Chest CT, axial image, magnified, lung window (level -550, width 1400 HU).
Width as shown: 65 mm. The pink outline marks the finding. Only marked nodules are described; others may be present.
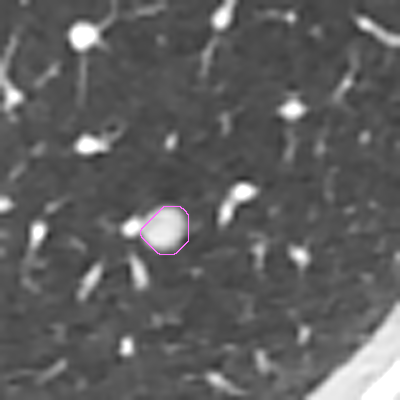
FINDINGS: There is a solid nodule in the lung, measuring about 0.8 x 0.7 cm.